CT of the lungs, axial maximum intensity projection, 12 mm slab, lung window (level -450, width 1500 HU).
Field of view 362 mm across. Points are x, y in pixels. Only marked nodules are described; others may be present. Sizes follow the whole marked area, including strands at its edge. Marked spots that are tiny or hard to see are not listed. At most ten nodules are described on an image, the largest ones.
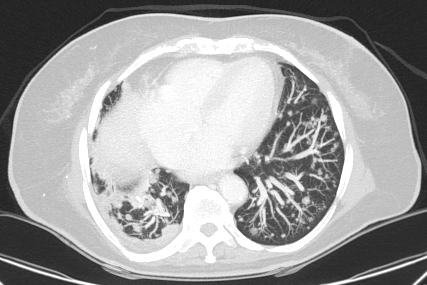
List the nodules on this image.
This projection shows many nodules. (1) Nodule, 9 mm, in the left lower lung, posterior, at (254, 231). (2) 13 by 5 mm irregular nodule or cluster of touching nodules in the left lower lung, at (277, 134). (3) 8 by 5 mm nodule in the left lower zone, at (280, 116). (4) Nodule, 6 mm, in the left lower zone, at (288, 124). (5) Nodule, 7 mm, in the left lower lung, anterior, at (290, 113). (6) 9 mm nodule in the left lower zone, posterior, at (306, 201). (7) Irregular nodule or cluster of touching nodules, 12 by 6 mm, in the left lower zone, at (315, 160). (8) Cluster of touching nodules or irregular nodule, 24 by 14 mm, in the left lower zone, at (315, 120). (9) Nodule, 6 mm, in the left lower lung, at (320, 173). (10) 12 by 6 mm nodule in the left lower lung, at (336, 145).